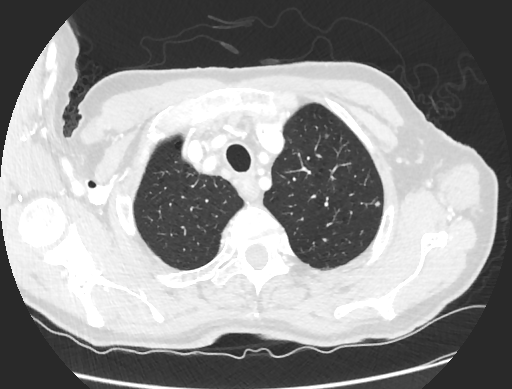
CT of the chest, series of six axial images, cranial to caudal, lung window settings.
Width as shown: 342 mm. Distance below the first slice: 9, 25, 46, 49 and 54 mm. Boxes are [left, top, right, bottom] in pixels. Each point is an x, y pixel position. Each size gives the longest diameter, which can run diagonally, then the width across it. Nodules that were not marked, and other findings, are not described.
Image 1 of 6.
This slice shows a nodule of about 4 mm in the left upper lung, peripheral. It lies at (378, 204).
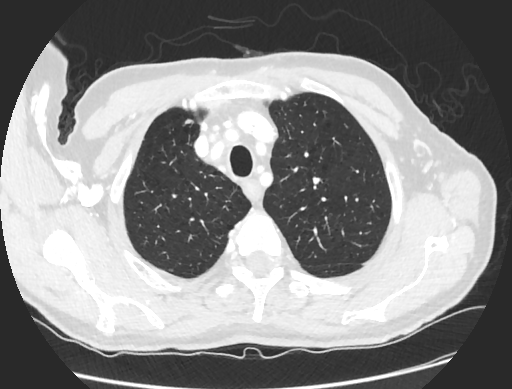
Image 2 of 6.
Nodule in the upper zone of the right lung, anteriorly, peripheral, about 4 mm. Its bounding box is [186, 120, 192, 123].
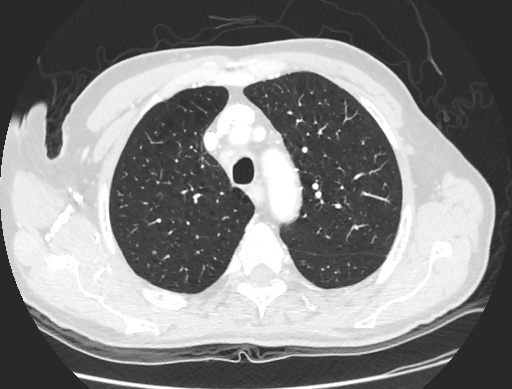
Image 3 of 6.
This slice shows a nodule of about 3 mm in the right upper zone, posteriorly, away from the chest wall. It lies at (154, 253).
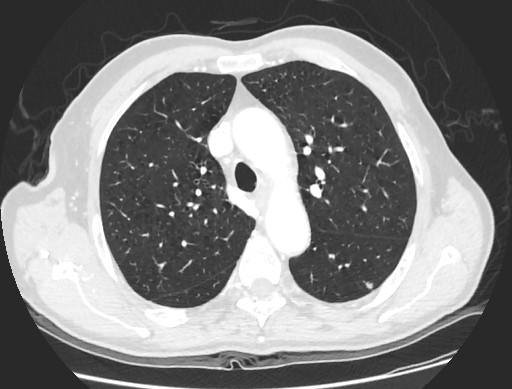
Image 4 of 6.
There is a nodule in the left upper zone, posterior, against the costal pleura, measuring about 4 mm. Location on the image: (369, 286).
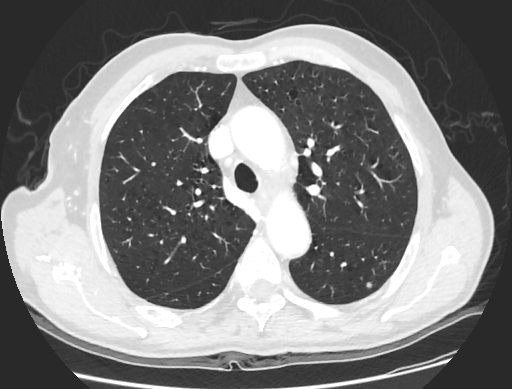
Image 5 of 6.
A nodule is seen in the left upper zone, posterior, abutting the pleura; it measures about 4 mm on this slice. Position: (369, 286).
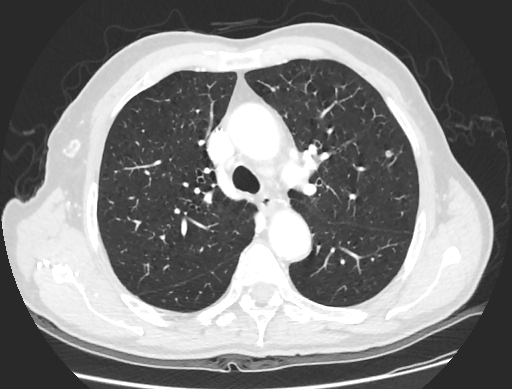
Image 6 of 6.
A nodule is seen in the left upper lung; it measures about 6 mm on this slice. Position: [386, 150, 392, 158].
Summary: These slices show multiple nodules in both lungs.